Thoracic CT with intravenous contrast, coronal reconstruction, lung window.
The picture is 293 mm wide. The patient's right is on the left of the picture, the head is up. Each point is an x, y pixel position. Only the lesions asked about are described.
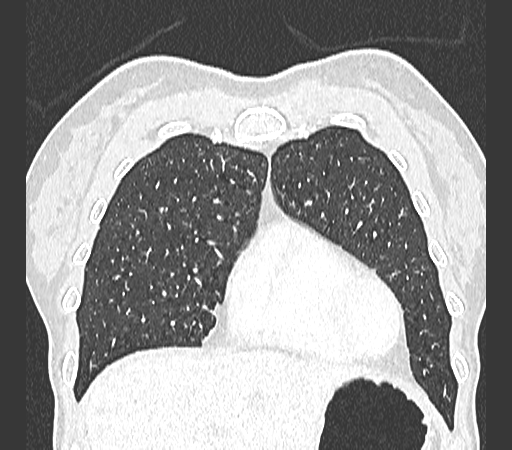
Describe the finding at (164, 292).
Pulmonary nodule in the right lung, about 3 mm.